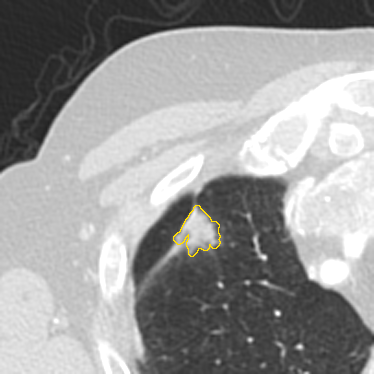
Thoracic CT, targeted axial image, lung window (level -500, width 1500 HU).
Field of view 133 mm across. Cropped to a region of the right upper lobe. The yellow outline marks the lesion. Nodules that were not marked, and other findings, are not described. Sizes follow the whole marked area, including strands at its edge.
- Findings: A solid pulmonary nodule is seen in the right upper lobe; it measures about 17 x 16 mm on this slice.